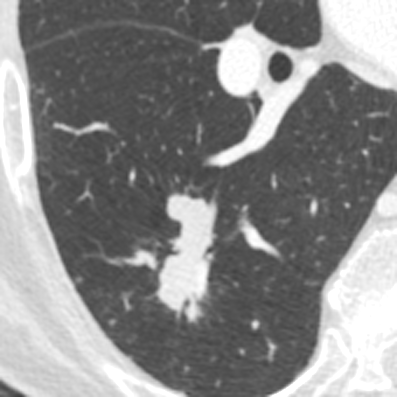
Thoracic CT, axial slice, magnified, lung window.
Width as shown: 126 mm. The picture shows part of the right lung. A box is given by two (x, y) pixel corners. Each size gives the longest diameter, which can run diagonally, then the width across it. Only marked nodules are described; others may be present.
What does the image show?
Solid mass in the right lung, subpleural, about 42 x 25 mm.
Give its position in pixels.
It lies within (156, 194)-(221, 325).